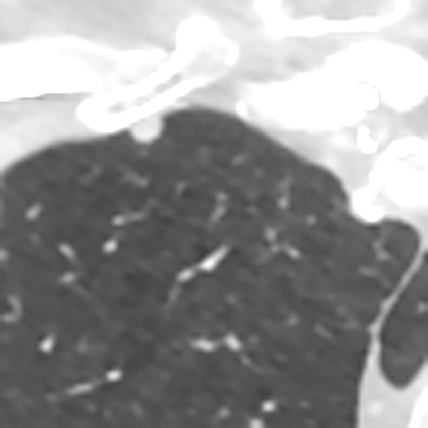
Chest CT, axial image, magnified, lung window settings.
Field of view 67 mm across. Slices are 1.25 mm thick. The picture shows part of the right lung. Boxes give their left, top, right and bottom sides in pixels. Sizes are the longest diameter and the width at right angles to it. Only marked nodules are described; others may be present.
{"findings": "This slice shows a lung nodule of about 5 mm in the right lung.", "position": "Its bounding box is left=132, top=118, right=163, bottom=146."}